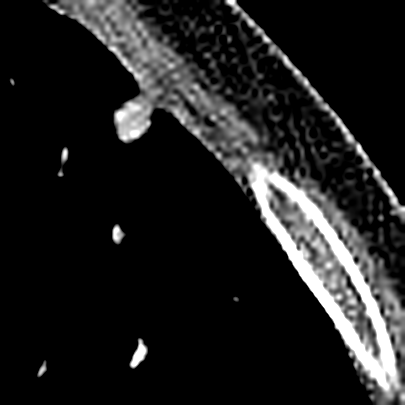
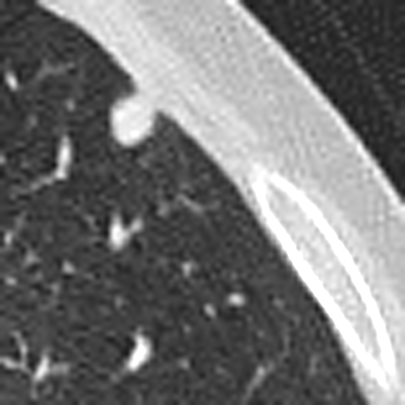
CT of the chest, one nodule in several planes.
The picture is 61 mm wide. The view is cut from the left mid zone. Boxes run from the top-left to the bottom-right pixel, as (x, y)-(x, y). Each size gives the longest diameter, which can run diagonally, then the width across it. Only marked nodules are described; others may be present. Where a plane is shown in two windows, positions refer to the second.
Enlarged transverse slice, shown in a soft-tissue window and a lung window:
Solid nodule in the mid zone of the left lung, abutting the pleura, about 0.8 x 0.7 cm. It is dense throughout, with no ground-glass part. It lies within (110, 95)-(157, 150).
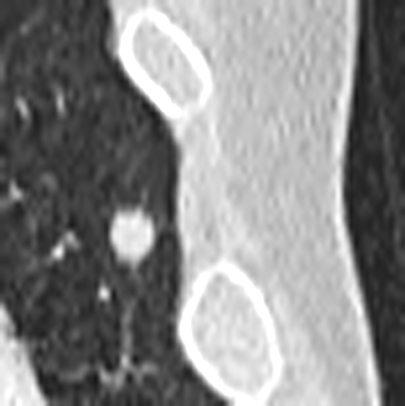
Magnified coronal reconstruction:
There is a solid nodule in the mid zone of the left lung, measuring about 0.8 x 0.7 cm. Position: (112, 207)-(156, 261).
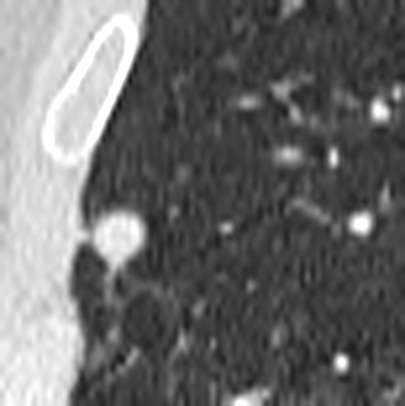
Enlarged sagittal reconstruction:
There is a solid nodule in the left mid lung, measuring about 0.9 x 0.8 cm. Its bounding box is (96, 207)-(150, 264).
IMPRESSION: Solid nodule in the left mid lung. It is 0.8 x 0.7 cm at its widest and spans 9 mm craniocaudally.